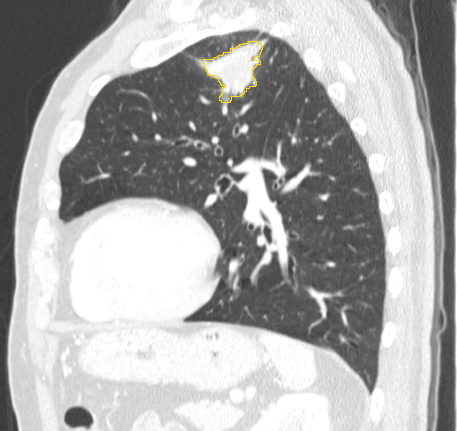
Thoracic CT with intravenous contrast, sagittal reconstruction, lung window settings.
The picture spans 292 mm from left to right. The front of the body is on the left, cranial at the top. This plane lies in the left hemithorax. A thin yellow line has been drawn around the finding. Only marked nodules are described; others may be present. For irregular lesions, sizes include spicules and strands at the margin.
{"findings": "This plane shows a solid mass of about 4.4 x 3.6 cm in the left apical lung."}